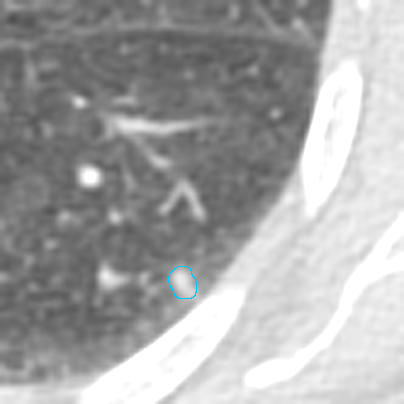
Chest CT, enlarged axial slice, lung window (level -600, width 1600 HU).
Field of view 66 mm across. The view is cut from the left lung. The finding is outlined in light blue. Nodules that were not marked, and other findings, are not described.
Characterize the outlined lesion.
This slice shows a pulmonary nodule of about 5 mm in the left lung.